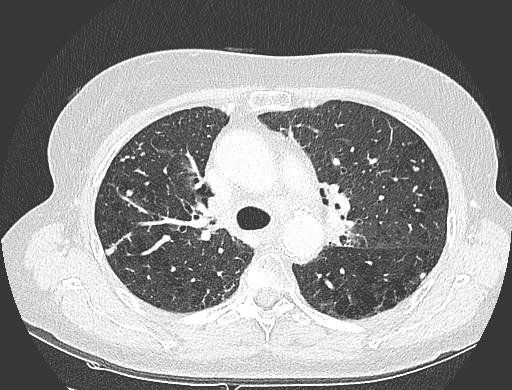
CT of the lungs with intravenous contrast, axial image, lung window (level -600, width 1500 HU).
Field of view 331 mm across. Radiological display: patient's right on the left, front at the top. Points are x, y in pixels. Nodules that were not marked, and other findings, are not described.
This slice shows four pulmonary nodules. (1) Nodule, 0.9 x 0.5 cm, in the upper zone of the right lung, abutting the pleura, at (110, 251). (2) 0.5 x 0.5 cm nodule in the upper zone of the right lung, away from the chest wall, at (129, 193). (3) 0.5 x 0.4 cm nodule in the left lung, at (416, 169). (4) 0.5 x 0.4 cm nodule in the left upper lung, posteriorly, at (423, 275).